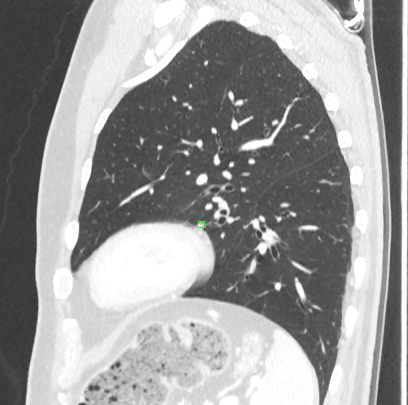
Thoracic CT with intravenous contrast, sagittal reformat, lung window settings.
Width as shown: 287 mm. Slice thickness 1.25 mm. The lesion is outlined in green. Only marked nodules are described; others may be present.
- Findings: There is a nodule in the lung, measuring about 4 mm.